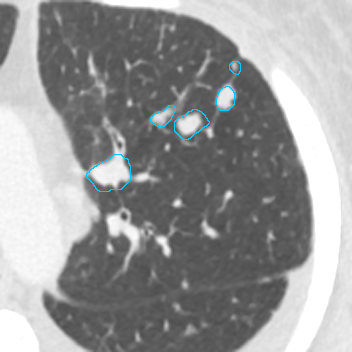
CT of the chest, transverse slice, magnified, lung window settings.
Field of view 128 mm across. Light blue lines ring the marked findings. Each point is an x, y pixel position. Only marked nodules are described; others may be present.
- Findings: This slice shows five pulmonary nodules. (1) 1.5 x 1.2 cm solid nodule, at (113, 174). (2) Nodule, 0.9 x 0.4 cm, surrounded by aerated lung, at (160, 119). (3) 1.2 x 0.9 cm nodule, away from the chest wall, at (186, 126). (4) Nodule, 0.8 x 0.6 cm, at (225, 100). (5) 0.4 x 0.3 cm nodule, subpleural, at (235, 66).
- Impression: Five pulmonary nodules, the largest 1.5 cm on this slice.